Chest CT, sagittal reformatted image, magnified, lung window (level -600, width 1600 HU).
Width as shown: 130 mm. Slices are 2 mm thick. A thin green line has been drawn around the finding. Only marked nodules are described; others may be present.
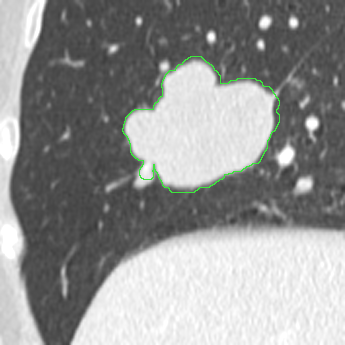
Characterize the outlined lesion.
A solid mass is seen in the lung; it measures about 5.9 x 4.9 cm on this plane.